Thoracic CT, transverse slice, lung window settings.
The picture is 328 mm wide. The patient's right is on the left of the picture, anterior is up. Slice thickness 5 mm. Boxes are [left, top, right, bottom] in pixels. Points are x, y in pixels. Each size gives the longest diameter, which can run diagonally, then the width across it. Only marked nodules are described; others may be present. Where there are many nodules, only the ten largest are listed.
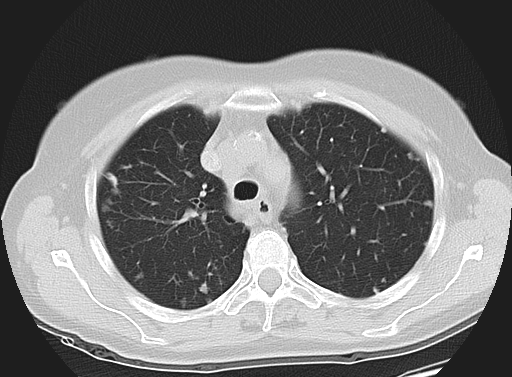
Numerous pulmonary nodules are seen on this slice. (1) Nodule, 0.6 x 0.4 cm, in the upper zone of the right lung, against the costal pleura, within [102, 203, 108, 211]. (2) Nodule, 0.4 x 0.4 cm, in the upper zone of the right lung, in contact with the chest wall pleura, within [105, 198, 111, 205]. (3) 0.6 x 0.5 cm nodule in the upper zone of the right lung, within [110, 188, 119, 195]. (4) 0.5 x 0.4 cm nodule in the right upper lung, posterior, within [137, 272, 144, 278]. (5) 0.6 x 0.4 cm nodule in the right upper zone, posterior, within [180, 297, 186, 307]. (6) 0.9 x 0.6 cm nodule in the right upper lung, posteriorly, peripheral, within [199, 281, 207, 294]. (7) 0.4 x 0.3 cm nodule in the right upper lung, posterior, within [206, 298, 212, 302]. (8) Nodule, 0.4 x 0.4 cm, in the left upper lung, posteriorly, against the costal pleura, within [373, 287, 379, 292]. (9) 0.6 x 0.4 cm nodule in the left upper lung, anteriorly, close to the pleura, at (410, 155). (10) Nodule, 0.7 x 0.5 cm, in the left upper zone, in contact with the chest wall pleura, within [424, 200, 433, 208].